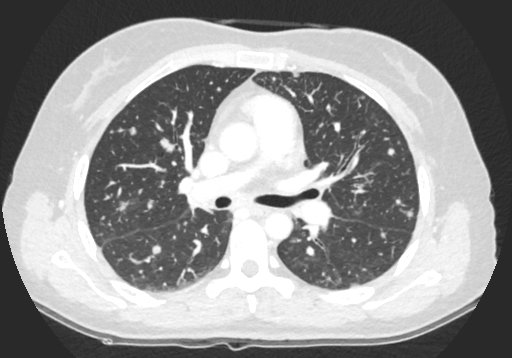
CT of the lungs, axial image, lung window (level -550, width 1400 HU).
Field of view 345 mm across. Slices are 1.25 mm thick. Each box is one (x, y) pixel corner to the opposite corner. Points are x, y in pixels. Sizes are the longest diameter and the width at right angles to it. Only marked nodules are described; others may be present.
Nine nodules are seen on this slice. (1) 7 by 5 mm nodule in the mid zone of the right lung, away from the chest wall, within (119, 202) to (127, 211). (2) Nodule, 6 by 4 mm, in the mid zone of the right lung, at (133, 132). (3) 7 mm nodule in the right mid lung, posterior, surrounded by aerated lung, within (153, 246) to (161, 254). (4) 8 by 6 mm nodule in the mid zone of the right lung, away from the chest wall, within (161, 138) to (169, 149). (5) 7 by 5 mm nodule in the mid zone of the left lung, posteriorly, surrounded by aerated lung, within (306, 246) to (314, 256). (6) Nodule, 6 by 4 mm, in the mid zone of the left lung, posteriorly, within (380, 231) to (386, 239). (7) Nodule, 5 mm, in the mid zone of the left lung, subpleural, at (391, 152). (8) 5 mm nodule in the mid zone of the left lung, at (399, 202). (9) 5 mm nodule in the mid zone of the left lung, peripheral, within (407, 211) to (413, 217).